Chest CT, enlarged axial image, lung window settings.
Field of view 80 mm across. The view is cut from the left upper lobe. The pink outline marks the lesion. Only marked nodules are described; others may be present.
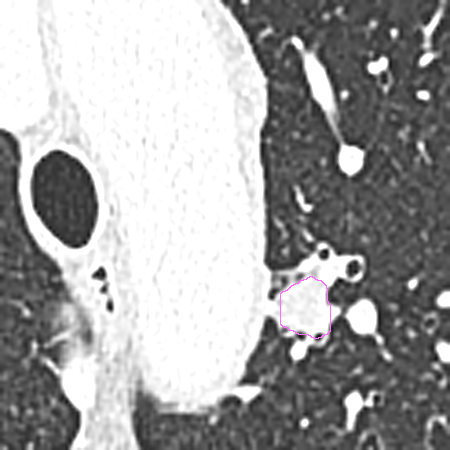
FINDINGS: There is a solid nodule in the left upper lobe, measuring about 10 by 9 mm.